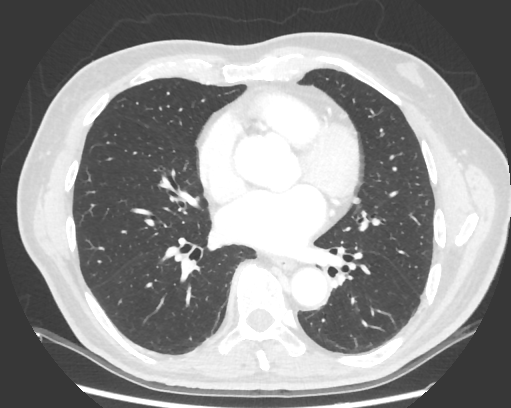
CT of the lungs, whole-chest slice followed by magnified views.
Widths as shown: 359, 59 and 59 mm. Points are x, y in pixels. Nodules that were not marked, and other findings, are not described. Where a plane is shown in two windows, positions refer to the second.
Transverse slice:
Nodule in the left lung, about 6 mm. Location on the image: (357, 200).
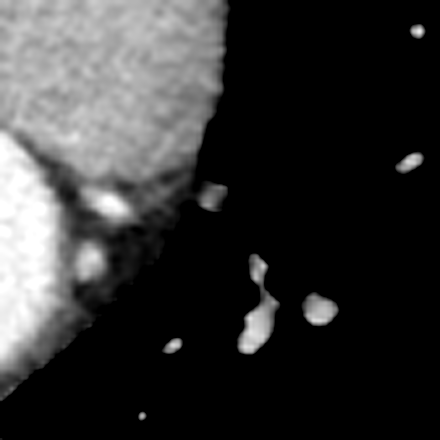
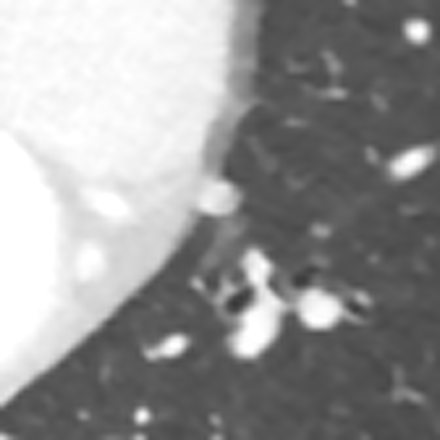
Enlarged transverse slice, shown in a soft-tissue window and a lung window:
A nodule is seen in the lung; it measures about 6 mm on this slice. It lies at (222, 196).
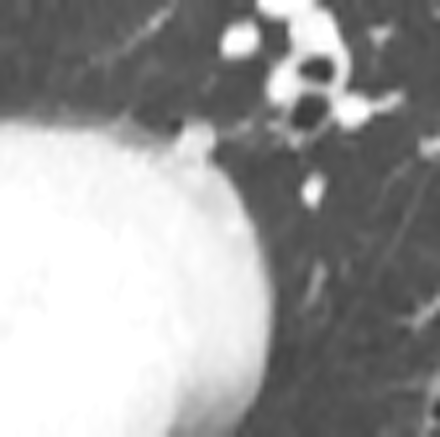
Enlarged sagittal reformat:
This plane shows a nodule of about 5 mm in the lung. It lies at (199, 134).
Impression: Nodule in the left lung. It is 6 mm at its widest and spans 4 mm craniocaudally.